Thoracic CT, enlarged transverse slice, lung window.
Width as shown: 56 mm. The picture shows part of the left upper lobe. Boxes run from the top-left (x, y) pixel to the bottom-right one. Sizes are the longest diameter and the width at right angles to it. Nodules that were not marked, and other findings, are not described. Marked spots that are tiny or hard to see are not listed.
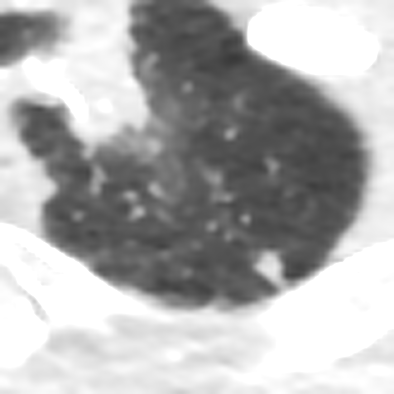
- Findings: Lung nodule in the left upper lobe, about 6 x 4 mm.
- Position: (259, 255) to (287, 290).